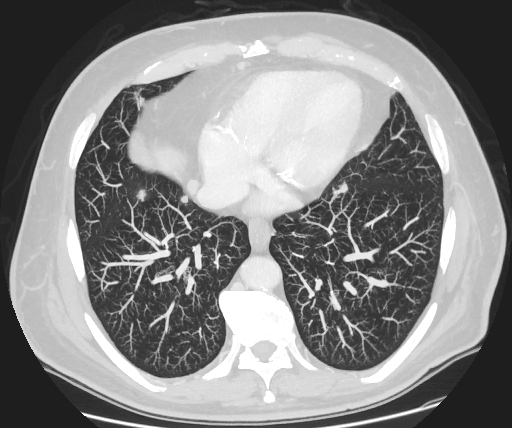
CT of the lungs, axial MIP over 11 mm, lung window.
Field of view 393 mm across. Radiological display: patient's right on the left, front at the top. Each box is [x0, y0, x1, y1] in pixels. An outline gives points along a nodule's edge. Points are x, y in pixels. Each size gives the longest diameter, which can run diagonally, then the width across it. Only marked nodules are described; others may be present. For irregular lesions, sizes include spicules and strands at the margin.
FINDINGS: This projection shows at least three nodules. (1) Solid nodule, 1.0 x 0.8 cm, in the lower zone of the right lung, within [136, 189, 147, 201]. (2) 0.9 x 0.7 cm nodule in the lower zone of the right lung, within [180, 194, 189, 204]. (3) Irregular nodule or cluster of touching nodules, 2.1 x 1.0 cm, in the left lower lung, outline 344,180 337,189 334,189 334,195 331,200 331,203 339,194 346,193 348,191 348,186.
Conclusion: Multiple pulmonary nodules in both lungs, up to 2.1 cm here.